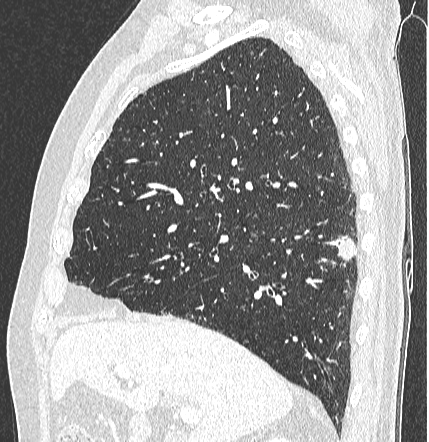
CT of the lungs, contrast-enhanced, sagittal reformat, lung window.
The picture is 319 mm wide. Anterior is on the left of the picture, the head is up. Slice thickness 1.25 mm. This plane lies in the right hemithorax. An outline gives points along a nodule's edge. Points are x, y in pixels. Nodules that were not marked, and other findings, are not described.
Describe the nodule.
This plane shows a solid nodule of about 16 by 15 mm in the mid zone of the right lung, posterior.
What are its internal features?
It is dense throughout, with no ground-glass part.
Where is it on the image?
Its edge follows 346,239 343,242 340,242 338,246 338,253 343,259 350,259 356,253 357,249 356,245 351,239.